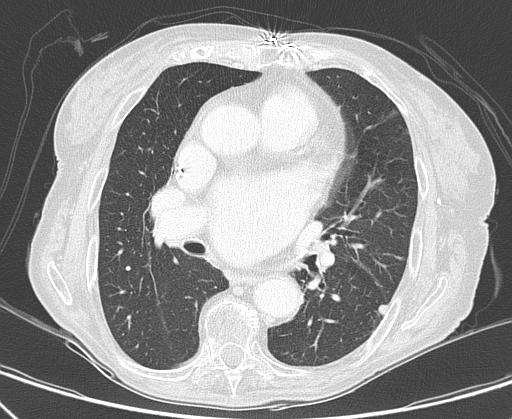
CT of the chest, contrast-enhanced, transverse slice through the mid lungs, lung window (level -600, width 1600 HU).
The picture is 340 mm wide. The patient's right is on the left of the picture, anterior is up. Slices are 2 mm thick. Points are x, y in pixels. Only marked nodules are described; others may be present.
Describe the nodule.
There is a solid nodule in the mid zone of the left lung, posteriorly, abutting the pleura, measuring about 7 mm.
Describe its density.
It is of uniform soft-tissue density and hides the vessels within it.
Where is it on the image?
Location on the image: (383, 309).